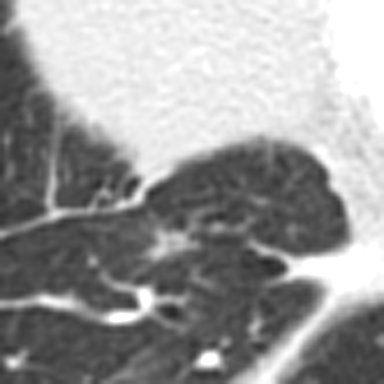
Chest CT, enlarged transverse slice, lung window settings.
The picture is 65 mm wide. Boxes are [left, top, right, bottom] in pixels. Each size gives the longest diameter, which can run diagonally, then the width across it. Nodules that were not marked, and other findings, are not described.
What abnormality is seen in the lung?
Nodule in the lung, about 0.9 x 0.4 cm.
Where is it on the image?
Its bounding box is [153, 236, 201, 263].